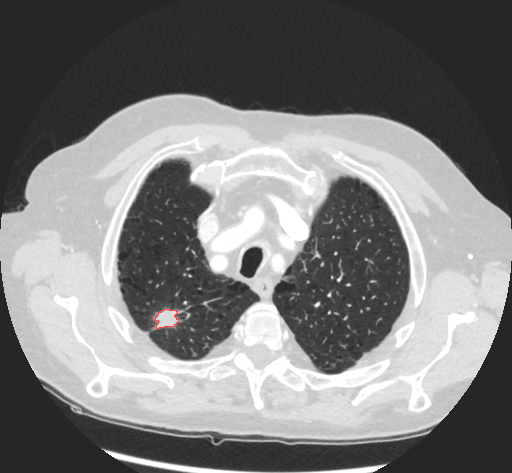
Thoracic CT, transverse slice, lung window settings.
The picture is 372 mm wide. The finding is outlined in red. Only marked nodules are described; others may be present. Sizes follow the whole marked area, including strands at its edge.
On this image: There is a lobulated or irregular solid nodule in the right upper lobe, posteriorly, peripheral, measuring about 18 x 14 mm.
IMPRESSION: Solid nodule in the right upper lobe, 18 mm.